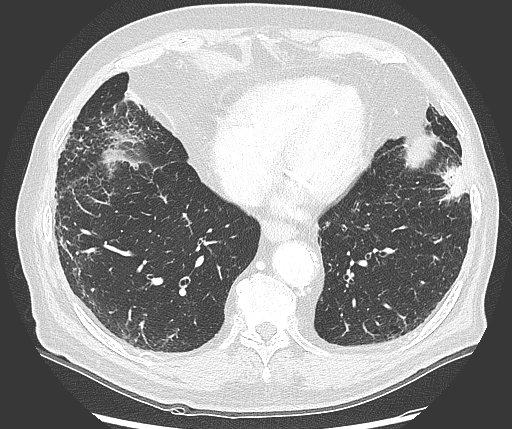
CT of the chest, contrast-enhanced, series of five axial images, cranial to caudal, lung window.
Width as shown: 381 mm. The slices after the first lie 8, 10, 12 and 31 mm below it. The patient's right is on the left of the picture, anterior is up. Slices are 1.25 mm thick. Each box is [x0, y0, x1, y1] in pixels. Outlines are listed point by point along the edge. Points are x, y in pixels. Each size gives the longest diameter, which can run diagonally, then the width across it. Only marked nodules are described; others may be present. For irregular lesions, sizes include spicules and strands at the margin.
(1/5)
This slice shows a solid nodule of about 28 by 23 mm in the left lower lung. Its edge follows 461,166 454,167 448,170 442,177 442,180 448,189 445,199 447,200 458,198 468,193 469,189 464,181.
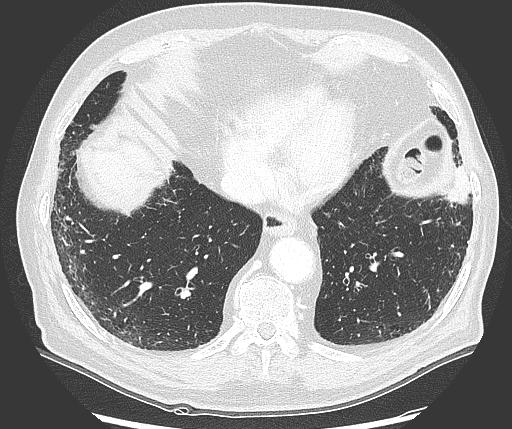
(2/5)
There is a solid mass in the lower zone of the left lung, measuring about 30 by 21 mm. It is of uniform soft-tissue density and hides the vessels within it. Its edge follows 462,165 458,169 454,185 445,199 466,205 471,193 471,186 467,174.
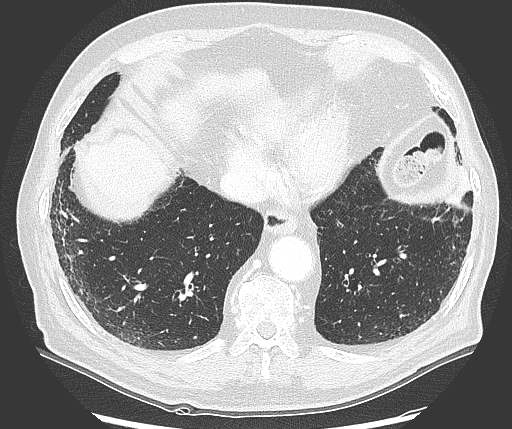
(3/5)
There is a solid nodule in the left lower lung, measuring about 29 by 14 mm. Its outline runs through 465,169 464,169 459,186 446,199 447,203 455,206 458,205 463,198 463,196 468,191 471,190 470,182.
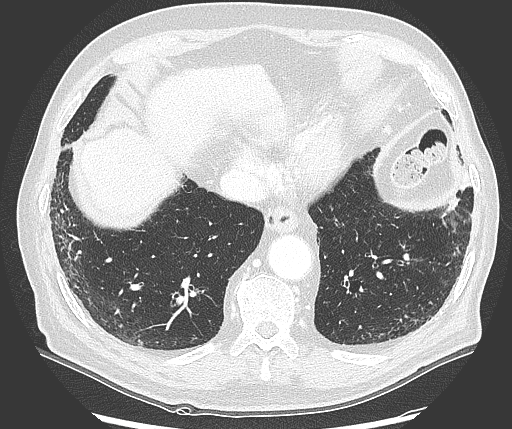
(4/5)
This slice shows two pulmonary nodules. (1) Solid nodule, 14 by 6 mm, in the lower zone of the left lung, within [445, 198, 458, 213]. (2) 21 by 10 mm solid nodule in the left lower zone, within [459, 165, 472, 193].
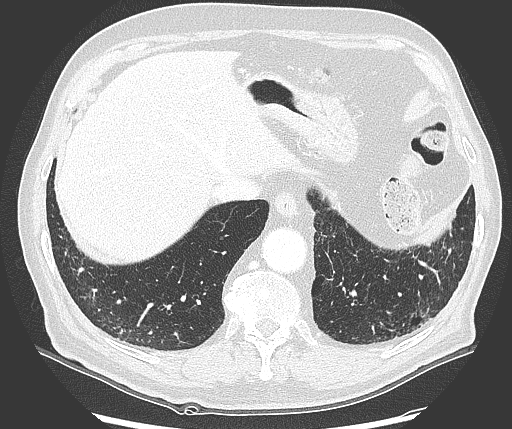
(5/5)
No marked nodule on this slice.
Summary: These slices show multiple lesions in the left lung.